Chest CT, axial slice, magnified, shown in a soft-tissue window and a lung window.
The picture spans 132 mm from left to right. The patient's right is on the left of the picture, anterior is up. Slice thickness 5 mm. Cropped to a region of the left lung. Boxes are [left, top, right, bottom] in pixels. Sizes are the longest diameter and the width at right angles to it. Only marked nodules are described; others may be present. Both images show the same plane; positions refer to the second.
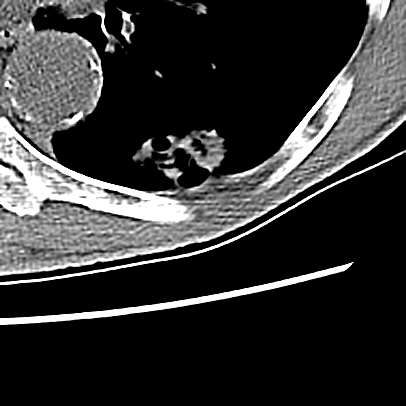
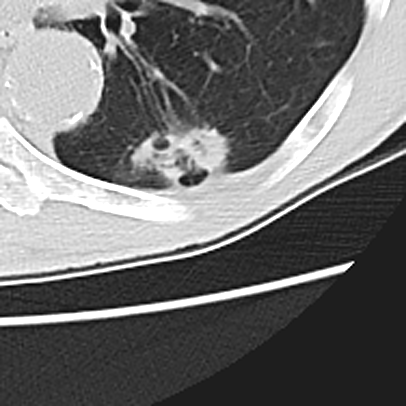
FINDINGS: A mass is seen in the left lung, against the costal pleura; it measures about 32 by 20 mm on this slice. A small air space lies inside it, an air bronchogram or a cavity. It lies within [132, 130, 228, 189].
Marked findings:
Left lung: mass, 32 mm.